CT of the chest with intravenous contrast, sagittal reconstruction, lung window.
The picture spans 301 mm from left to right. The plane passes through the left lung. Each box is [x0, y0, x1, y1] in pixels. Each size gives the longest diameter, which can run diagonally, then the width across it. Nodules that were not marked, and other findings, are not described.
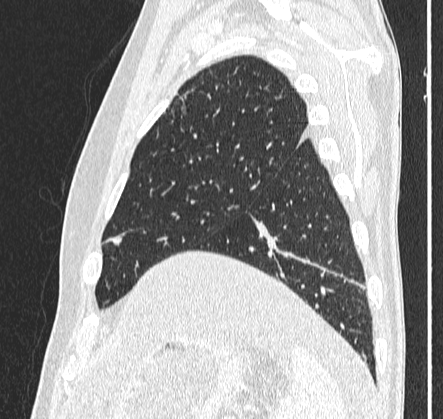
FINDINGS: There is a rounded solid pulmonary nodule in the left lung, anterior, measuring about 8 mm. It lies within [112, 237, 122, 246].
Conclusion: 8 mm solid pulmonary nodule in the left lung.